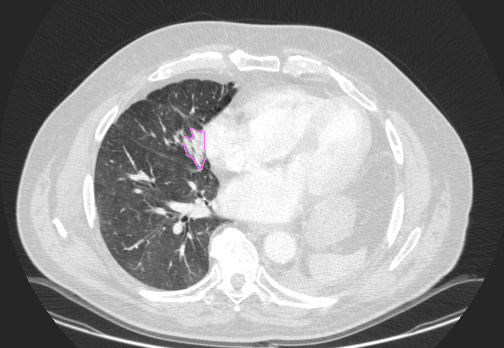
Thoracic CT, contrast-enhanced, axial slice, lung window settings.
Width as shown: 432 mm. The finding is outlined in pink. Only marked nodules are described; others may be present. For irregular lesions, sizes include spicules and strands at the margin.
Findings: A solid lung mass is seen in the lung, anterior; it measures about 35 by 19 mm on this slice.